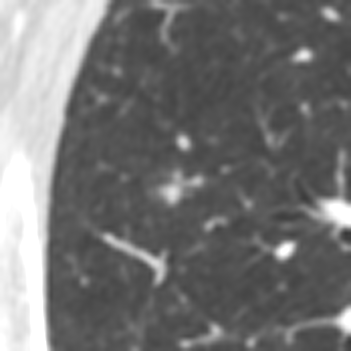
CT of the lungs, magnified transverse slice, lung window.
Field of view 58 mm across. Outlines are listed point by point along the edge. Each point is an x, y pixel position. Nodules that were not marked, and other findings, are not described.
FINDINGS: This slice shows a nodule of about 4 mm in the lung. Outline: (163, 186) (162, 199) (175, 200) (179, 187).